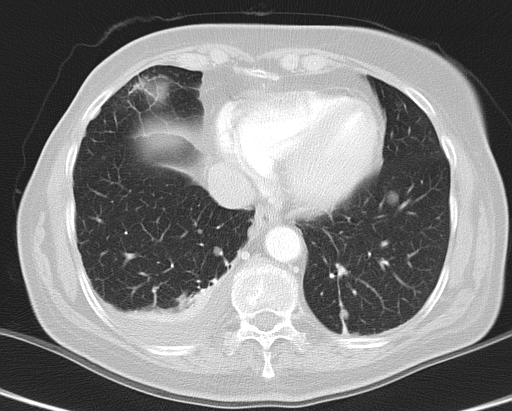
CT of the chest, an overview slice, then enlarged views.
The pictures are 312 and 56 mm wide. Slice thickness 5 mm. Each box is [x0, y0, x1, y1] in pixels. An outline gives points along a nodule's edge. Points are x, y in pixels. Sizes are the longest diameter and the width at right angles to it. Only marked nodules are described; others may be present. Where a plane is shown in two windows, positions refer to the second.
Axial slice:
There are four pulmonary nodules on this slice. (1) Nodule, 4 mm, in the right lower lung, away from the chest wall, at (199, 230). (2) Nodule, 7 x 5 mm, in the lower zone of the right lung, posteriorly, within [213, 247, 223, 255]. (3) Nodule, 8 x 6 mm, in the left lower zone, posterior, close to the pleura, within [340, 310, 349, 321]. (4) 12 x 10 mm nodule in the left lower lung, away from the chest wall, within [387, 189, 400, 205].
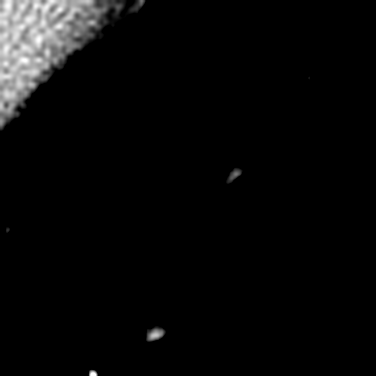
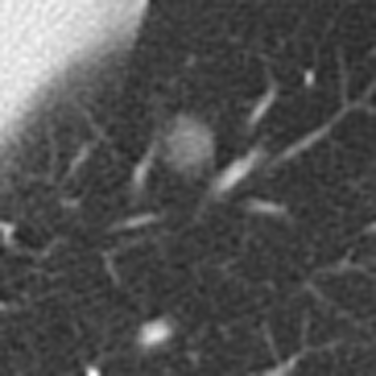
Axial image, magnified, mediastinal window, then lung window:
There is a nodule in the lung, surrounded by aerated lung, measuring about 12 x 10 mm. Outline: 209,107 179,108 166,125 171,176 194,177 221,160 222,134.
Impression: Multiple pulmonary nodules in both lungs.